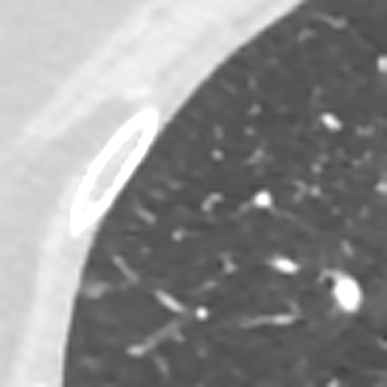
CT of the lungs, enlarged axial image, lung window (level -600, width 1500 HU).
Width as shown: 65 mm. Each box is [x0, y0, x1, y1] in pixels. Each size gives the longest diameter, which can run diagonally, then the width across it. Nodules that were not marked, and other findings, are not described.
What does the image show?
A nodule is seen in the lung, subpleural; it measures about 0.5 x 0.3 cm on this slice.
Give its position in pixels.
Its bounding box is [84, 282, 113, 302].